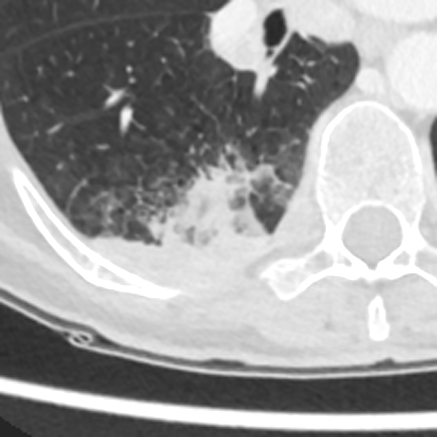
Chest CT, enlarged transverse slice, lung window settings.
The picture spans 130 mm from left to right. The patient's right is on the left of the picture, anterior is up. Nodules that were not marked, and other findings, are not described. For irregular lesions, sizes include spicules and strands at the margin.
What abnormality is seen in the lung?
This slice shows a mass of about 62 x 38 mm in the lung.